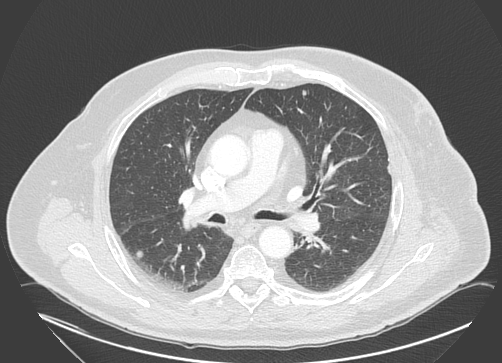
Chest CT, axial image, lung window settings.
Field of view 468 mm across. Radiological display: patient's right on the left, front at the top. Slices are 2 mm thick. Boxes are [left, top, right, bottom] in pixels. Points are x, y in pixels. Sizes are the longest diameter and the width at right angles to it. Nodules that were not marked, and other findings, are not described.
FINDINGS: Two nodules are seen on this slice. (1) 7 mm solid lung nodule in the right mid zone, posteriorly, within [137, 251, 143, 257]. (2) 5 mm lung nodule in the left mid zone, anterior, at (304, 92).
Impression: Multiple pulmonary nodules in both lungs, up to 7 mm here.